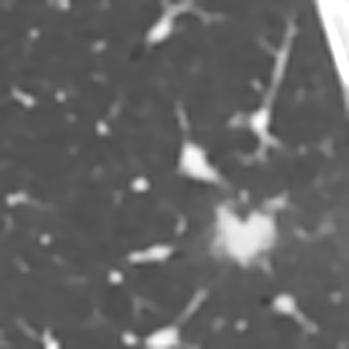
CT of the chest, magnified axial slice, lung window settings.
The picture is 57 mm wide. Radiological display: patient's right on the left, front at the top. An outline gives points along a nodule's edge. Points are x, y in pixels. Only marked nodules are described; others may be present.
Findings: A solid nodule is seen in the lung; it measures about 9 mm on this slice. This slice passes near its upper edge. Its outline runs through 270,212 245,223 228,221 227,243 236,258 271,240.